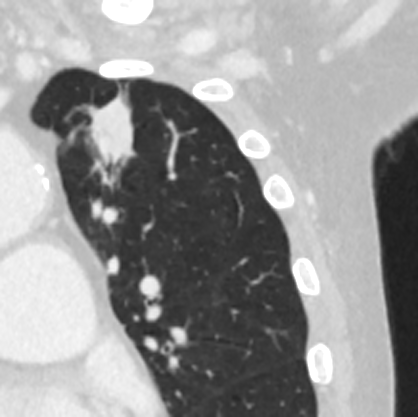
CT of the chest, enlarged coronal reformatted image, lung window (level -450, width 1500 HU).
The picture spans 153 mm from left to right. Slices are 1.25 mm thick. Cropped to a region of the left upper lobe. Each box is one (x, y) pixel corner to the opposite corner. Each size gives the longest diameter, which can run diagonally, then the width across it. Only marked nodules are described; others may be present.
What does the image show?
A solid lung nodule is seen in the left upper lobe; it measures about 23 by 20 mm on this plane.
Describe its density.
It is dense throughout, with no ground-glass part.
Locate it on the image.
It lies within (91, 98) to (135, 157).